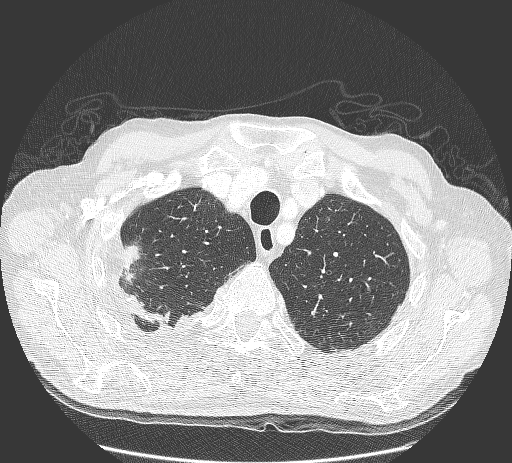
Thoracic CT, four axial slices from top to bottom, lung window.
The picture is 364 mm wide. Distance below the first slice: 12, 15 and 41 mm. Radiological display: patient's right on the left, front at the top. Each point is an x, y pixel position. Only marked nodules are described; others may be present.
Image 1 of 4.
A nodule is seen in the right upper lobe; it measures about 17 by 12 mm on this slice. Position: (131, 257).
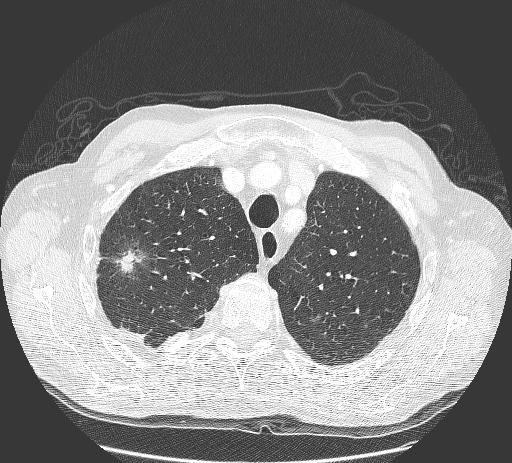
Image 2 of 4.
Nodule in the right upper lobe, about 16 by 13 mm. It lies at (127, 260).
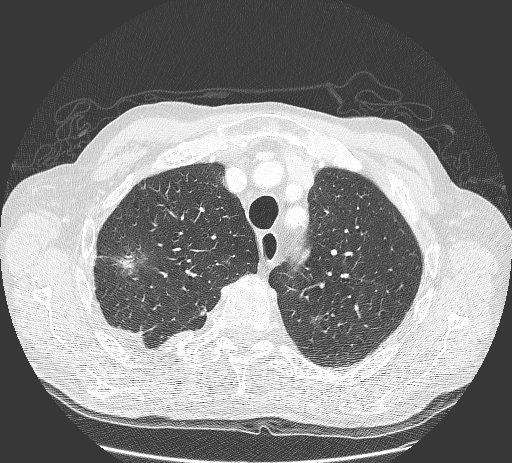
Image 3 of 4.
There is a nodule in the right upper lobe, measuring about 11 by 10 mm. Location on the image: (126, 261).
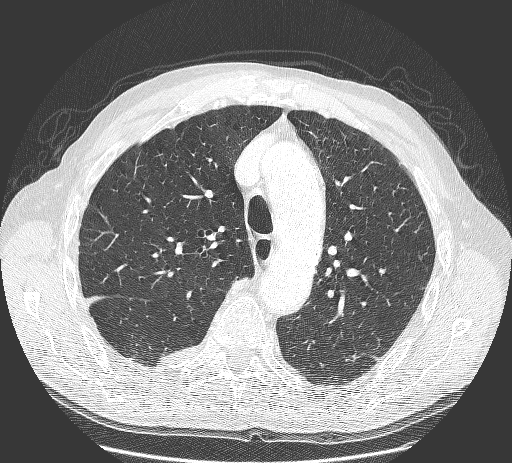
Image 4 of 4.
No nodule is marked on this slice.
Summary: Nodule in the right upper lobe, up to 17 mm on these images.